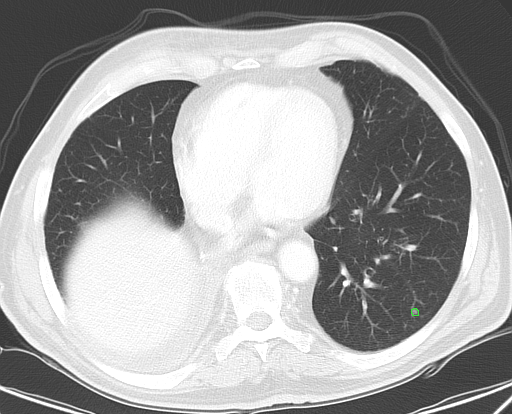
Thoracic CT, axial slice, lung window.
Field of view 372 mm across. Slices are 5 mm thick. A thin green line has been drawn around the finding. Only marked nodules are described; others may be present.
{"findings": "This slice shows a nodule of about 5 mm in the lower zone of the left lung, posteriorly, peripheral."}